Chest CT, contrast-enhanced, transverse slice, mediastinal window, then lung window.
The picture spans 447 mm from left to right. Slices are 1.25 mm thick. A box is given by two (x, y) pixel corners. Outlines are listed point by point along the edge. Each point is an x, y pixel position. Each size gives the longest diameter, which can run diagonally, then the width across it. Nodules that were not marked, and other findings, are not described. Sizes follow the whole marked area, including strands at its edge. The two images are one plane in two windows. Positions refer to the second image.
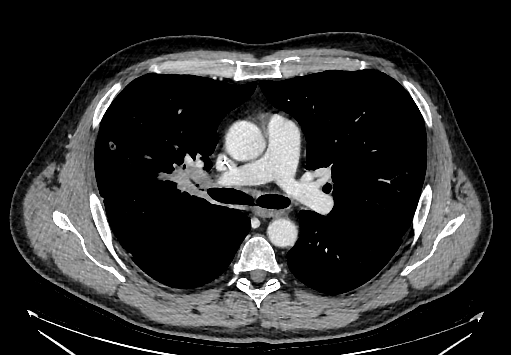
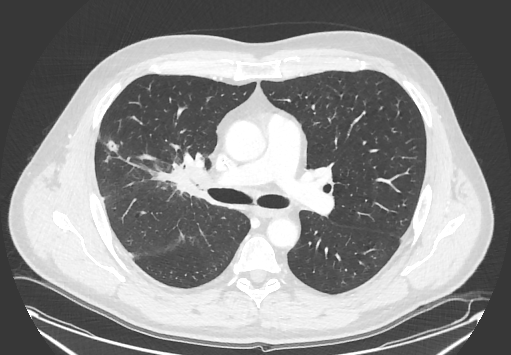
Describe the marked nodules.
Two lesions are seen on this slice. (1) Solid nodule, 1.2 x 0.8 cm, in the right lung, within (106, 141)-(118, 152). (2) 6.2 x 3.0 cm solid mass in the right lung, outline (158, 173) (157, 179) (162, 181) (171, 180) (179, 189) (201, 197) (215, 205) (221, 205) (206, 193) (209, 186) (216, 186) (206, 176) (201, 163) (183, 162) (170, 174).